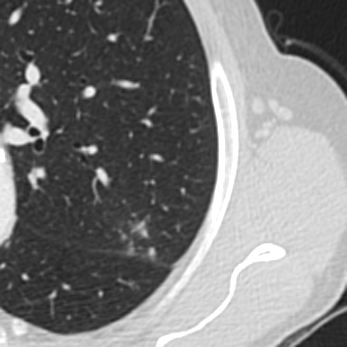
Thoracic CT, enlarged axial slice, lung window (level -450, width 1500 HU).
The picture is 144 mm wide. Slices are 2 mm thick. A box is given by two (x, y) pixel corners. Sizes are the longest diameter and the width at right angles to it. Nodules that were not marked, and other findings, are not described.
{"findings": "Two nodules are seen on this slice. (1) 0.7 x 0.5 cm solid nodule, within (135, 222)-(147, 237). (2) 0.6 x 0.4 cm nodule, subpleural, within (148, 246)-(155, 260).", "impression": "Two pulmonary nodules, the largest 0.7 cm on this slice."}